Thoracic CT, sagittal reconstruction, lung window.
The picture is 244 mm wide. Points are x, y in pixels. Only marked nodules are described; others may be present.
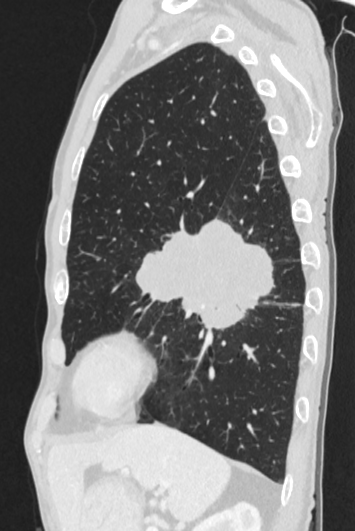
There is a solid mass in the mid zone, measuring about 95 x 76 mm. Location on the image: (215, 273).